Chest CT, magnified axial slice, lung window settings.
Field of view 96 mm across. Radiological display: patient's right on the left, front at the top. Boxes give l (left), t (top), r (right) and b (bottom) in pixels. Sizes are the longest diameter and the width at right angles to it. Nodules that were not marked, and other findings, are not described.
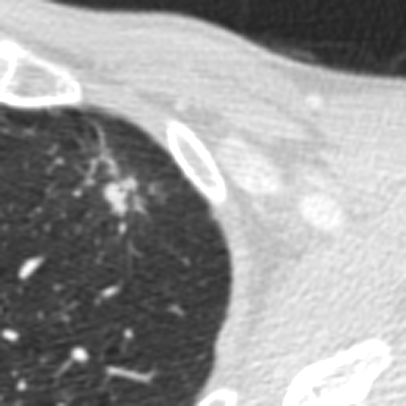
On this image: A solid nodule is seen in the lung; it measures about 11 by 10 mm on this slice. It is larger on the slices above. Position: l=104, t=179, r=144, b=219.